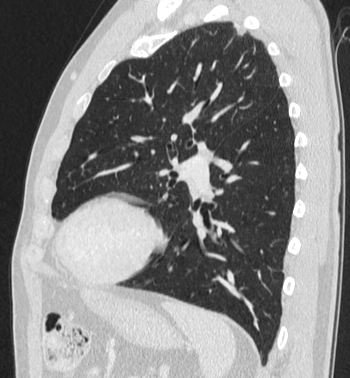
Chest CT, sagittal reconstruction, lung window settings.
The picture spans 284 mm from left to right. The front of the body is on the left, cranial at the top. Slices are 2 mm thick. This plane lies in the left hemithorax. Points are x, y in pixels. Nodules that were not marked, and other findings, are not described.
This plane shows a solid nodule of about 1.4 x 0.9 cm in the left upper lobe, posteriorly. It is of uniform soft-tissue density and hides the vessels within it. Location on the image: (241, 31).